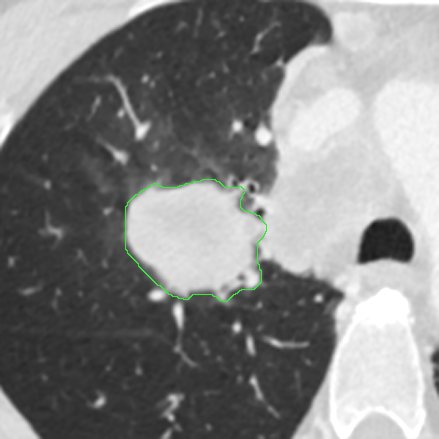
Thoracic CT, transverse slice, magnified, lung window.
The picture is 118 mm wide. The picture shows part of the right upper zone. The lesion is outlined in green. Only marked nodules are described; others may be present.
On this image: There is a solid mass in the right upper lung, measuring about 4.1 x 3.4 cm.